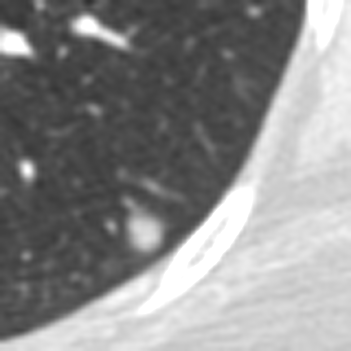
CT of the chest, series of four enlarged axial images, cranial to caudal, lung window settings.
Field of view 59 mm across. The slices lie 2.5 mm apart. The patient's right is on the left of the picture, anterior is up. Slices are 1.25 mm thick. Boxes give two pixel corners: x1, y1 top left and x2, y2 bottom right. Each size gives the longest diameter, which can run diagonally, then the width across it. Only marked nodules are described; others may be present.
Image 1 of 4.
Solid nodule in the lung, about 0.6 x 0.6 cm. This slice passes near its upper edge. Position: x1=132 y1=224 x2=165 y2=253.
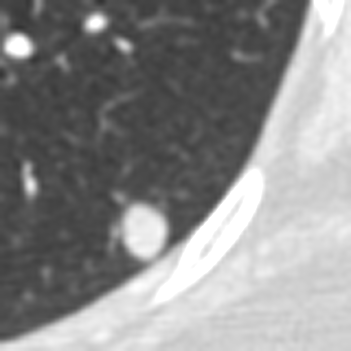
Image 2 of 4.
At this level it is about 1.0 x 0.8 cm. Position: x1=123 y1=206 x2=170 y2=262.
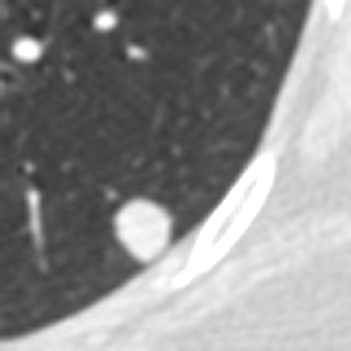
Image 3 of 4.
About 1.1 x 0.9 cm here. It is dense throughout, with no ground-glass part. Its bounding box is x1=118 y1=202 x2=170 y2=262.
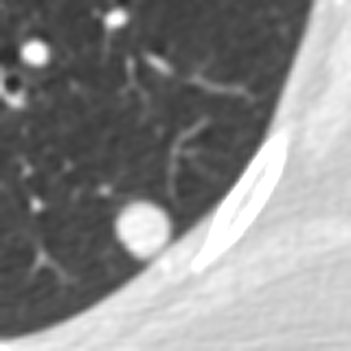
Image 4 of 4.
It measures about 1.0 x 0.8 cm on this slice. Position: x1=118 y1=206 x2=166 y2=262.
Summary: Solid nodule in the lung, up to 1.1 cm on these images.